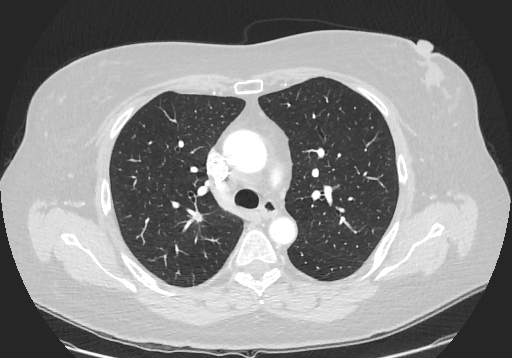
CT of the chest, contrast-enhanced, whole-chest slice followed by magnified views.
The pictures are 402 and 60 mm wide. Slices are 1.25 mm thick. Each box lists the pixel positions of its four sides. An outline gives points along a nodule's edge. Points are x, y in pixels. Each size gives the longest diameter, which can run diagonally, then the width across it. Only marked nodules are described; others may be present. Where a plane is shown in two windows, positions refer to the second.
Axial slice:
There is a solid lesion in the upper zone of the right lung, away from the chest wall, measuring about 0.8 x 0.7 cm. It lies within left=193, top=212, right=202, bottom=221.
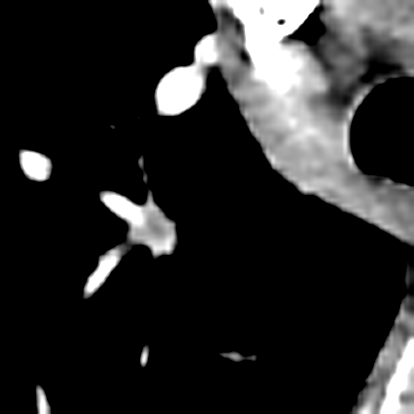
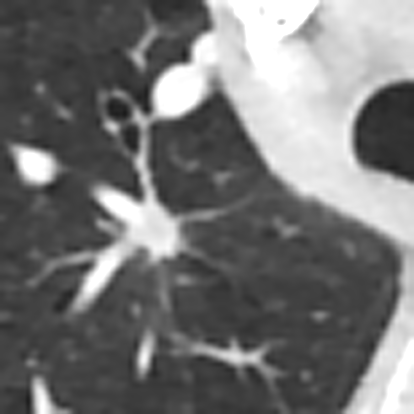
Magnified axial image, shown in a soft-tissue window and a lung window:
A solid lesion is seen in the lung, surrounded by aerated lung; it measures about 0.8 x 0.7 cm on this slice. Outline: (146, 206) (145, 222) (130, 233) (130, 244) (154, 257) (175, 256) (180, 226) (160, 206).
Conclusion: Solid lesion in the right upper lung, up to 0.8 cm on these images.